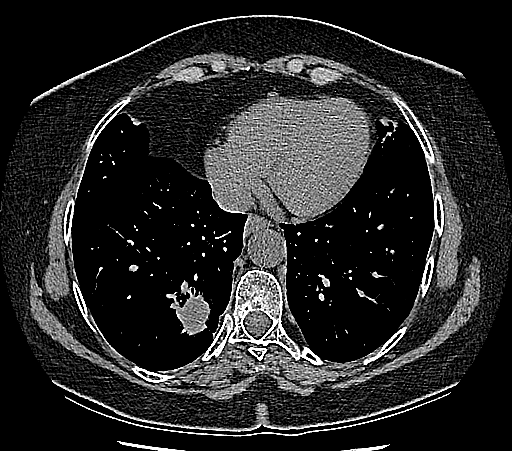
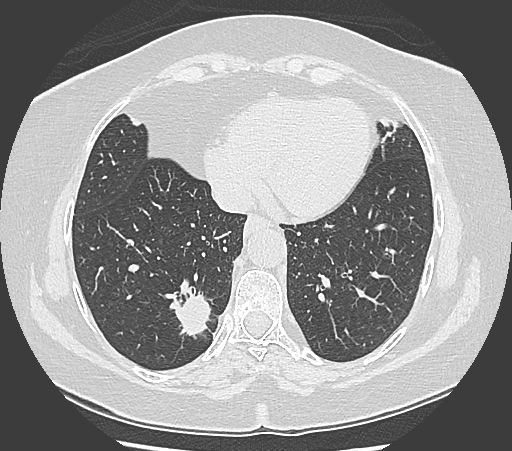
CT of the chest, axial slice at the level of the lower lung zones, mediastinal window, then lung window.
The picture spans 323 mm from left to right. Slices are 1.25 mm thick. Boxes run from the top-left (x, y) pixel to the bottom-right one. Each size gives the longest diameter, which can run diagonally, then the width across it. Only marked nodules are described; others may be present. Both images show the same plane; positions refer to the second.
Solid nodule in the right lower lobe, posteriorly, about 27 by 22 mm. It is of soft-tissue attenuation, about 50 HU. It lies within (175, 294) to (210, 335).